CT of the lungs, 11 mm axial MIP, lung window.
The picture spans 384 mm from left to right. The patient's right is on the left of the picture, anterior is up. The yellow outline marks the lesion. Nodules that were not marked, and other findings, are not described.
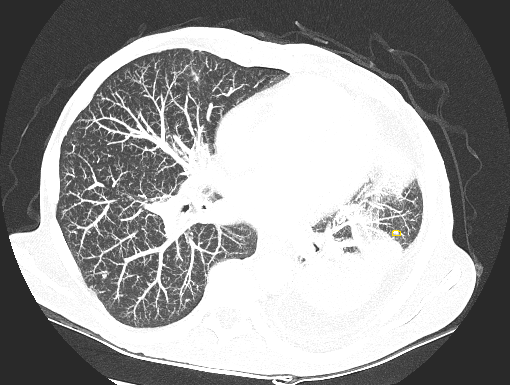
A nodule is seen in the left lung, posteriorly; it measures about 5 mm on this projection.